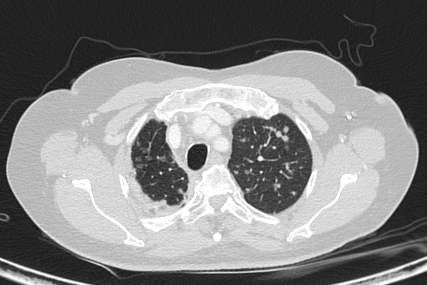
Chest CT with intravenous contrast, seven axial slices from top to bottom, lung window.
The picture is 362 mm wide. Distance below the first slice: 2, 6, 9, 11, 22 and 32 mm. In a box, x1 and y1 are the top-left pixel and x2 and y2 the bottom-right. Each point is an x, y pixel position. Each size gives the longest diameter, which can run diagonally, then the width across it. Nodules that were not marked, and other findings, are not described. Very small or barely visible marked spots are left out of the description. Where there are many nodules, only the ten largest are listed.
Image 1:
At least seven nodules are seen on this slice. (1) 3 mm pulmonary nodule in the left upper zone, at (235, 172). (2) 3 mm pulmonary nodule in the upper zone of the left lung, anteriorly, at (243, 140). (3) Pulmonary nodule, 3 mm, in the left upper zone, posteriorly, at (246, 189). (4) 5 mm pulmonary nodule in the upper zone of the left lung, anteriorly, subpleural, at (279, 134). (5) Irregular nodule or cluster of touching nodules, 6 mm, in the left upper lung, anterior, peripheral, within x1=282 y1=134 x2=288 y2=141. (6) Pulmonary nodule, 5 mm, in the upper zone of the left lung, anteriorly, close to the pleura, at (285, 130). (7) Pulmonary nodule, 2 mm, in the left upper lung, posterior, at (294, 194).
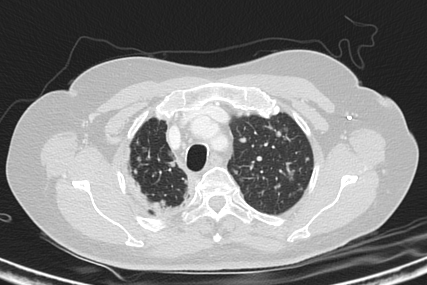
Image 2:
This slice shows at least five nodules. (1) 4 mm irregular nodule or cluster of touching nodules in the upper zone of the left lung, within x1=232 y1=170 x2=238 y2=174. (2) Pulmonary nodule, 7 x 5 mm, in the left upper zone, anteriorly, within x1=239 y1=137 x2=247 y2=142. (3) Cluster of touching nodules or irregular nodule, 6 x 3 mm, in the left upper lung, posterior, at (279, 186). (4) Pulmonary nodule, 5 mm, in the left upper zone, anterior, at (279, 134). (5) 4 mm pulmonary nodule in the left upper lung, subpleural, at (307, 159).
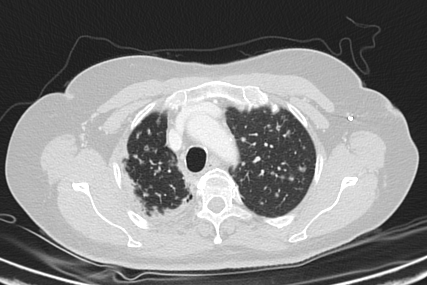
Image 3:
This slice shows at least seven nodules. (1) Pulmonary nodule, 4 mm, in the left upper lung, anterior, at (243, 139). (2) Pulmonary nodule, 4 mm, in the upper zone of the left lung, at (243, 163). (3) Pulmonary nodule, 4 mm, in the upper zone of the left lung, posterior, close to the pleura, at (262, 204). (4) 4 mm pulmonary nodule in the upper zone of the left lung, posterior, at (276, 195). (5) Pulmonary nodule, 4 mm, in the left upper lung, surrounded by aerated lung, at (283, 177). (6) Pulmonary nodule, 4 mm, in the left upper zone, at (290, 179). (7) Pulmonary nodule, 3 mm, in the upper zone of the left lung, peripheral, at (304, 147).
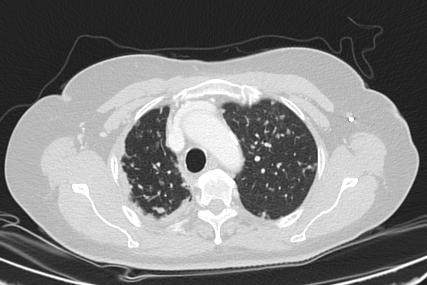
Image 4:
Seven nodules are seen on this slice. (1) 4 mm pulmonary nodule, anterior, at (224, 111). (2) 3 mm pulmonary nodule in the left upper lung, anteriorly, at (243, 138). (3) Pulmonary nodule, 4 mm, in the left upper zone, posterior, at (263, 214). (4) 4 x 2 mm pulmonary nodule in the upper zone of the left lung, anteriorly, at (264, 111). (5) Pulmonary nodule, 3 mm, in the upper zone of the left lung, posteriorly, at (273, 190). (6) Pulmonary nodule, 4 mm, in the left upper zone, anteriorly, close to the pleura, at (282, 117). (7) 4 mm pulmonary nodule in the upper zone of the left lung, subpleural, at (310, 167).
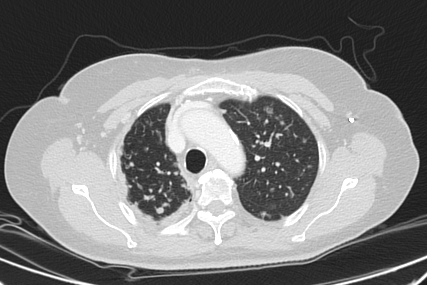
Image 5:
This slice shows seven pulmonary nodules. (1) 5 mm pulmonary nodule, anteriorly, within x1=221 y1=109 x2=227 y2=113. (2) Pulmonary nodule, 6 mm, in the left upper lung, posteriorly, against the costal pleura, at (263, 213). (3) 9 x 5 mm pulmonary nodule in the left upper lung, anterior, subpleural, within x1=264 y1=106 x2=273 y2=113. (4) Pulmonary nodule, 4 mm, in the left upper lung, posterior, away from the chest wall, at (271, 190). (5) 4 mm pulmonary nodule in the upper zone of the left lung, anteriorly, at (282, 122). (6) 4 mm pulmonary nodule in the left upper lung, at (304, 141). (7) Pulmonary nodule, 4 mm, in the upper zone of the left lung, peripheral, at (310, 166).
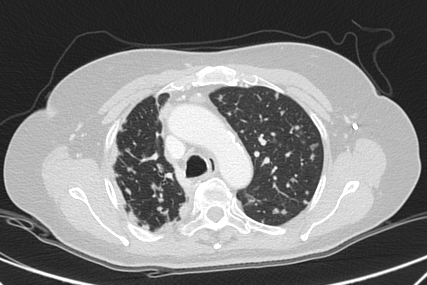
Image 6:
This slice shows at least 12 nodules. (1) Solid pulmonary nodule, 10 x 6 mm, in the left upper lung, posteriorly, within x1=245 y1=194 x2=255 y2=201. (2) 6 mm pulmonary nodule in the upper zone of the left lung, posterior, subpleural, within x1=273 y1=208 x2=279 y2=214. (3) Pulmonary nodule, 6 x 4 mm, in the left upper zone, anteriorly, abutting the pleura, at (276, 95). (4) Pulmonary nodule, 4 mm, in the left upper zone, anteriorly, at (283, 112). (5) 5 mm pulmonary nodule in the left upper lung, posterior, peripheral, at (284, 211). (6) Pulmonary nodule, 4 mm, in the upper zone of the left lung, at (297, 127). (7) 6 x 4 mm pulmonary nodule in the left upper zone, posteriorly, in contact with the chest wall pleura, within x1=303 y1=200 x2=309 y2=204. (8) Pulmonary nodule, 4 mm, in the upper zone of the left lung, posteriorly, close to the pleura, at (307, 192). (9) Pulmonary nodule, 5 x 3 mm, in the left upper zone, at (313, 155). (10) 8 x 4 mm pulmonary nodule in the left upper zone, close to the pleura, within x1=310 y1=143 x2=318 y2=150.
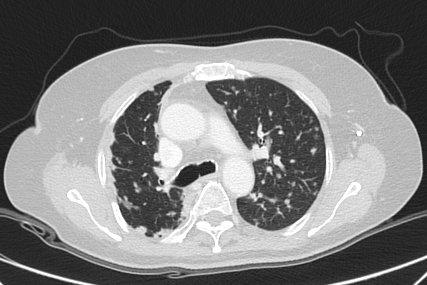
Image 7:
This slice shows many nodules. (1) 12 x 8 mm irregular nodule or cluster of touching nodules in the upper zone of the left lung, posteriorly, within x1=250 y1=193 x2=263 y2=202. (2) Irregular nodule or cluster of touching nodules, 7 x 5 mm, in the left lung, posteriorly, within x1=253 y1=219 x2=259 y2=226. (3) 4 mm pulmonary nodule in the left lung, at (263, 182). (4) 6 mm pulmonary nodule in the left lung, posterior, within x1=270 y1=199 x2=276 y2=205. (5) Pulmonary nodule, 5 mm, in the left lung, away from the chest wall, at (279, 176). (6) Pulmonary nodule, 6 mm, in the left lung, posteriorly, within x1=284 y1=199 x2=290 y2=205. (7) 6 x 4 mm pulmonary nodule in the left lung, away from the chest wall, at (293, 184). (8) Pulmonary nodule, 7 mm, in the mid zone of the left lung, within x1=310 y1=147 x2=317 y2=155. (9) Solid pulmonary nodule, 6 x 3 mm, in the mid zone of the left lung, posteriorly, at (315, 193). (10) Pulmonary nodule, 5 mm, in the mid zone of the left lung, at (317, 129).
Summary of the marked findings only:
Multiple pulmonary nodules.